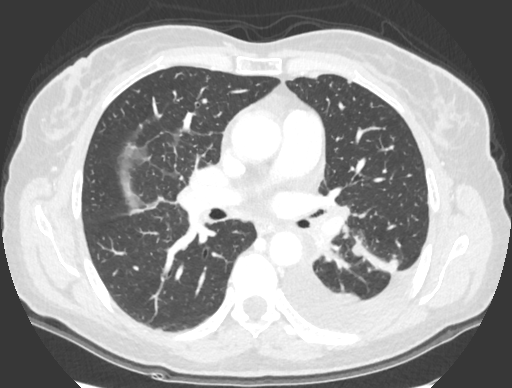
Thoracic CT, contrast-enhanced, axial image, lung window settings.
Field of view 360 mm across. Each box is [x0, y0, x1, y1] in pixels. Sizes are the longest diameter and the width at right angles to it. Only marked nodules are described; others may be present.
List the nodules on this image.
This slice shows two pulmonary nodules. (1) Nodule, 9 by 6 mm, in the left lung, posterior, away from the chest wall, within [353, 245, 362, 256]. (2) Solid nodule, 10 by 6 mm, in the left lung, posteriorly, within [390, 255, 398, 268].